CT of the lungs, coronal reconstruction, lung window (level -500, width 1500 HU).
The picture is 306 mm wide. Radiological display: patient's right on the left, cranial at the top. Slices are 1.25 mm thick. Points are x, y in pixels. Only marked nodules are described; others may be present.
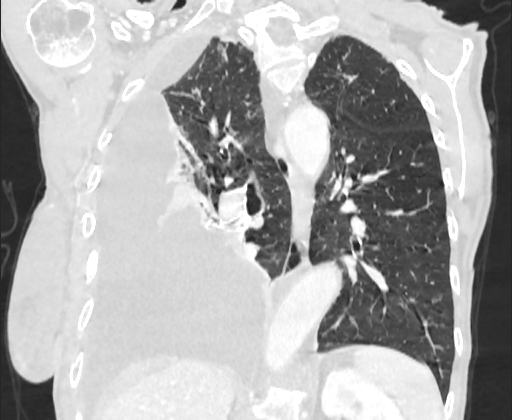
- Findings: There is a solid nodule in the left upper lobe, measuring about 6 mm.
- Position: It lies at (349, 78).